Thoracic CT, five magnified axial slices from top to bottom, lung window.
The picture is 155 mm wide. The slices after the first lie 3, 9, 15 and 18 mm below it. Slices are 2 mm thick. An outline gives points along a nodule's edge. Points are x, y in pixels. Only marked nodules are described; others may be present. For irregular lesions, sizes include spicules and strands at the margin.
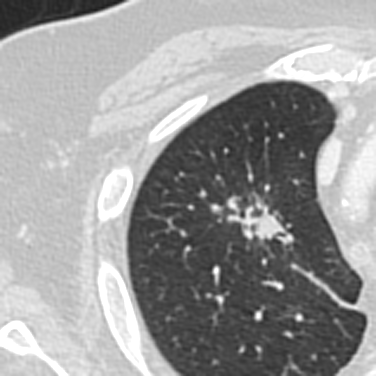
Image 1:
There is a solid mass in the lung, measuring about 13 by 12 mm. Outline: 264,215 259,219 255,233 261,240 271,242 278,233 284,233 285,230 272,215.
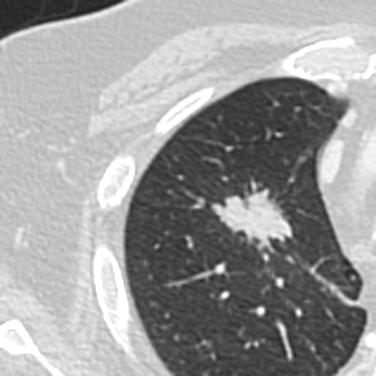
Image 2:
This slice shows a solid mass of about 33 by 20 mm in the lung, away from the chest wall. Its outline runs through 216,206 230,226 243,228 263,242 268,234 281,239 283,233 290,234 290,228 264,199 266,192 249,199 249,210 236,196 227,200 223,210.
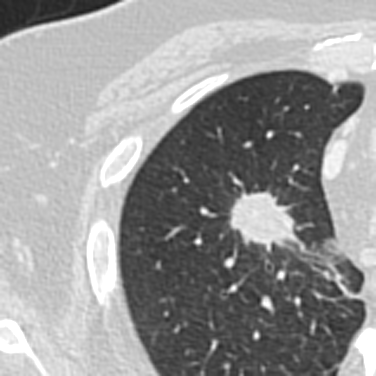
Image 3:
This slice shows a solid mass of about 28 by 21 mm in the lung, away from the chest wall. It is dense throughout, with no ground-glass part. Outline: 234,207 232,225 246,239 266,243 268,249 273,240 294,239 291,219 268,194 243,195.
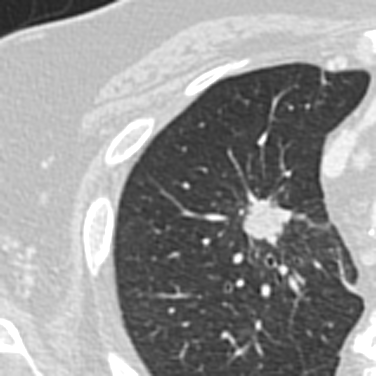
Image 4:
A solid mass is seen in the lung; it measures about 20 by 19 mm on this slice. Its edge follows 254,201 246,221 246,230 257,238 266,236 270,242 273,242 276,238 274,234 280,230 280,224 287,221 290,212 271,208 268,201.
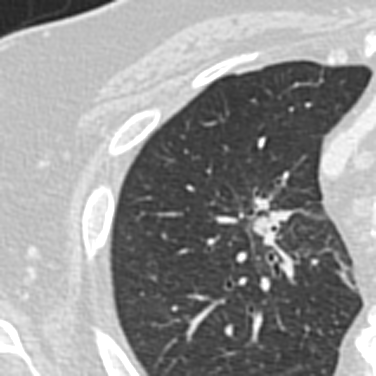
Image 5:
There is a solid mass in the lung, measuring about 18 by 15 mm. Its edge follows 253,230 258,235 264,235 270,229 278,228 294,214 273,213 268,201 258,199 254,211 266,212 269,216 256,220 253,223.
IMPRESSION: Solid mass in the lung, up to 33 mm on these images.